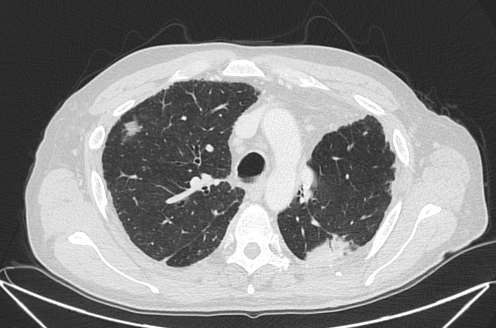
Thoracic CT, series of three axial images, cranial to caudal, lung window (level -500, width 1500 HU).
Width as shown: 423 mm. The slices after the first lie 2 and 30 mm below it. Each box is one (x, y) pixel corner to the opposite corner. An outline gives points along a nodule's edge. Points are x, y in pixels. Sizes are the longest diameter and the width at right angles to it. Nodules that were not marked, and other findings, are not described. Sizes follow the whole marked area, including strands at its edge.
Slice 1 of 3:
There is a nodule in the upper zone of the right lung, anteriorly, measuring about 18 x 16 mm. It lies within (123, 115) to (142, 135).
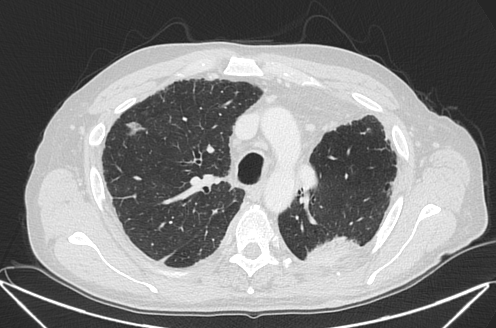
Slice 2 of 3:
About 17 x 11 mm here. It is larger on the slices above. Its edge follows 126,124 126,125 132,128 133,130 131,133 132,134 134,134 136,131 141,128 145,128 143,128 138,123 134,122 131,124.
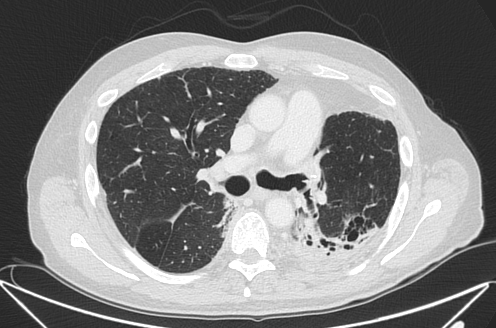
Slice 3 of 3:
No marked nodule on this slice.
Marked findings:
Nodule in the right upper zone, up to 18 mm on these images.